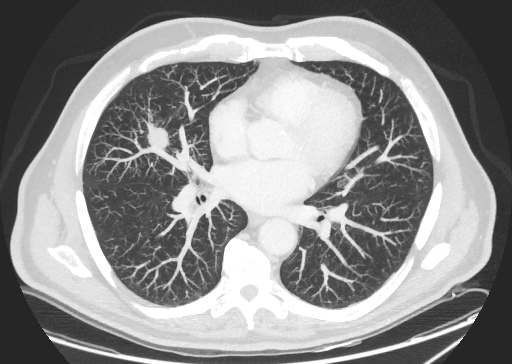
CT of the lungs, axial MIP over 11 mm, lung window (level -500, width 1500 HU).
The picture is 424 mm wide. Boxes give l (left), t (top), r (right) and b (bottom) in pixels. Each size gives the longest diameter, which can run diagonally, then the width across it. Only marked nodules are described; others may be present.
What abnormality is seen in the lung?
Solid nodule in the right lung, about 3.0 x 2.0 cm.
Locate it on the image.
Position: l=146, t=121, r=170, b=155.